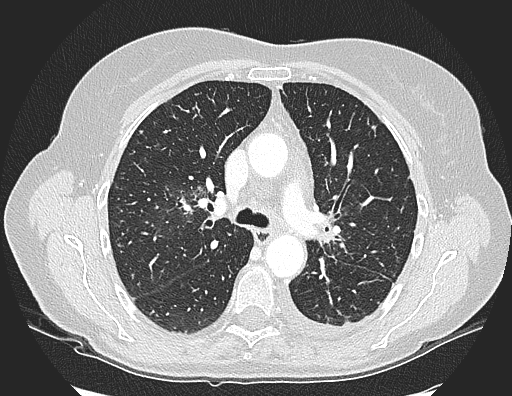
Thoracic CT with intravenous contrast, axial slice, lung window (level -500, width 1500 HU).
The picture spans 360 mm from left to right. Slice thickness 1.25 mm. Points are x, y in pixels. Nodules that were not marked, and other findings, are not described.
{"findings": "There is a pulmonary nodule in the right lung, anteriorly, subpleural, measuring about 4 mm.", "position": "It lies at (141, 131).", "impression": "Right lung: pulmonary nodule, 3 mm in average diameter."}